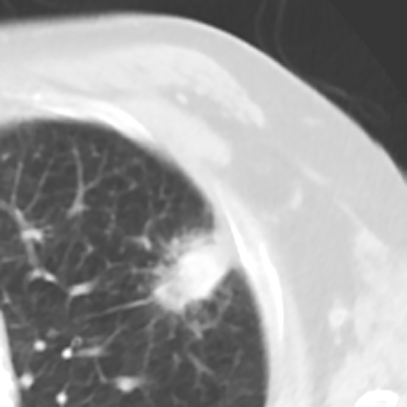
CT of the chest, enlarged transverse slice, lung window.
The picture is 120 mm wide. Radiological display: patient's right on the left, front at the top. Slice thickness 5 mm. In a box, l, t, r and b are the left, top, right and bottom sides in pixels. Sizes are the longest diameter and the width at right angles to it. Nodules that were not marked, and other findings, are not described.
There is a solid mass in the lung, measuring about 3.1 x 2.3 cm. Location on the image: l=152, t=217, r=239, b=316.